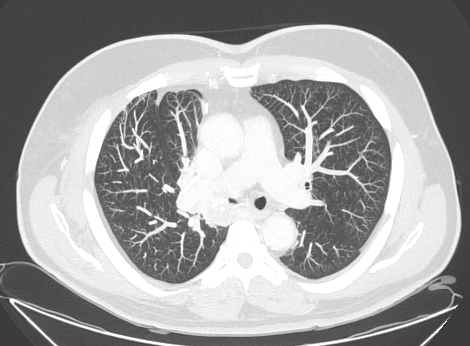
CT of the lungs, axial maximum intensity projection, 11 mm slab, lung window.
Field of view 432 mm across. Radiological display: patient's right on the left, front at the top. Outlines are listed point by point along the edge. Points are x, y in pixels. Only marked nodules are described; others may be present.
On this image: This projection shows a solid mass of about 3.5 x 2.7 cm in the right mid zone. Its edge follows (213, 192) (202, 210) (204, 216) (203, 218) (205, 222) (212, 227) (227, 227) (231, 224) (233, 218) (231, 210) (226, 205) (224, 205) (218, 195).
Conclusion: 3.5 cm solid mass in the right mid zone.